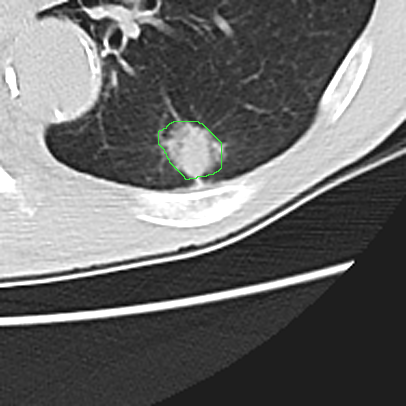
Chest CT, transverse slice, magnified, lung window.
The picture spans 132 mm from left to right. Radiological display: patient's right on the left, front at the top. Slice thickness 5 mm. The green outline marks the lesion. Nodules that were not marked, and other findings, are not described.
A mass is seen in the lung; it measures about 22 x 17 mm on this slice.